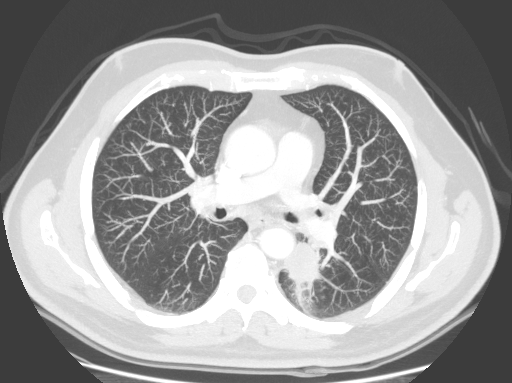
CT of the lungs, 11 mm axial MIP, lung window (level -600, width 1600 HU).
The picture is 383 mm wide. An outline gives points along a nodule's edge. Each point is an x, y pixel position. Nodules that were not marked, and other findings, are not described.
Findings: This projection shows a solid lung mass of about 3.3 x 2.8 cm in the mid zone of the left lung, posteriorly. Its outline runs through 295,244 284,262 284,267 288,270 294,285 305,283 311,285 313,281 320,279 318,253 309,244.
Summary: Left mid lung: solid lung mass, 3.3 cm.